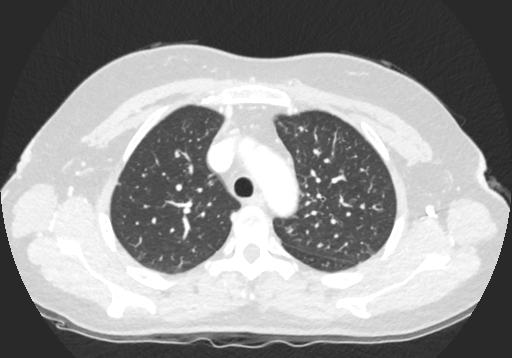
Thoracic CT, axial image, lung window.
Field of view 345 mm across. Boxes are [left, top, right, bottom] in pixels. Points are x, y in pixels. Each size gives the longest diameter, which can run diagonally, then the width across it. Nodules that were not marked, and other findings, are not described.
There are seven pulmonary nodules on this slice. (1) Nodule, 6 x 4 mm, in the upper zone of the right lung, anterior, away from the chest wall, at (177, 155). (2) Nodule, 4 mm, in the right upper zone, at (210, 182). (3) Nodule, 7 x 4 mm, in the right upper zone, within [229, 211, 236, 221]. (4) 5 mm nodule in the left upper lung, posteriorly, within [287, 228, 294, 232]. (5) 5 mm nodule in the left upper lung, anteriorly, surrounded by aerated lung, within [298, 126, 304, 132]. (6) 6 mm nodule in the left upper zone, posteriorly, within [316, 242, 324, 249]. (7) Nodule, 5 mm, in the left upper lung, away from the chest wall, at (363, 206).